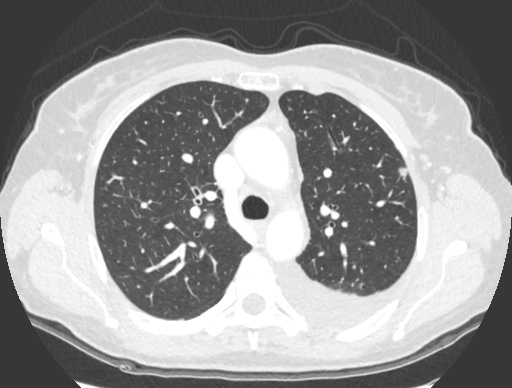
Thoracic CT with intravenous contrast, transverse slice, lung window (level -600, width 1500 HU).
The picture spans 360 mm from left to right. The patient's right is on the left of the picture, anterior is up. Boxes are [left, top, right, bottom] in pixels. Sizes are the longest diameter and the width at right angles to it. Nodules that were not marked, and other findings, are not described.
- Findings: Solid nodule in the left lung, about 9 x 6 mm.
- Appearance: It is of uniform soft-tissue density and hides the vessels within it.
- Position: [399, 168, 408, 179].
- Impression: Solid nodule in the left lung, 9 mm.